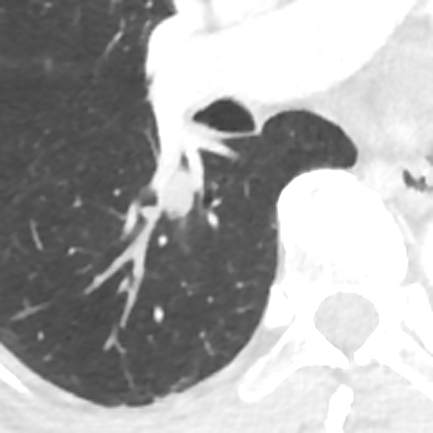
CT of the chest, series of four enlarged axial images, cranial to caudal, lung window settings.
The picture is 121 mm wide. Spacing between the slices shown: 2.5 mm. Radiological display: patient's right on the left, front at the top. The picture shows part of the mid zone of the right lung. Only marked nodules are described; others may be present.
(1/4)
There is a solid pulmonary nodule in the right mid lung, measuring about 16 x 10 mm.
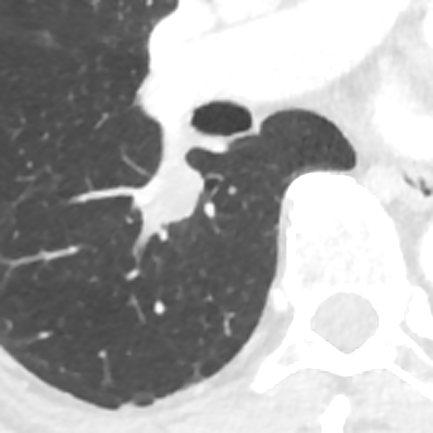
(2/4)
There is a solid pulmonary nodule in the mid zone of the right lung, measuring about 21 x 12 mm.
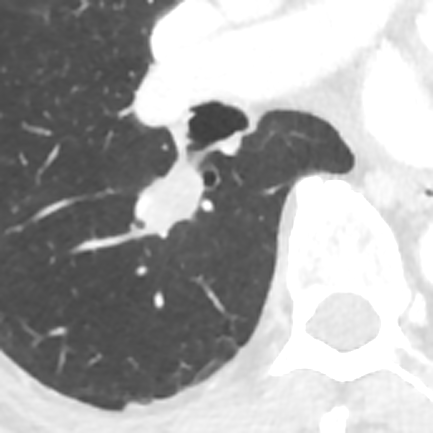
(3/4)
There is a solid pulmonary nodule in the right mid zone, away from the chest wall, measuring about 21 x 14 mm. It is dense throughout, with no ground-glass part.
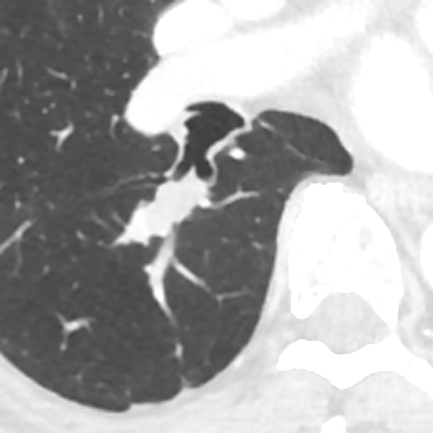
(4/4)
There is a solid lung mass in the mid zone of the right lung, surrounded by aerated lung, measuring about 31 x 13 mm.
Summary: Solid pulmonary nodule in the mid zone of the right lung, up to 31 mm on these images.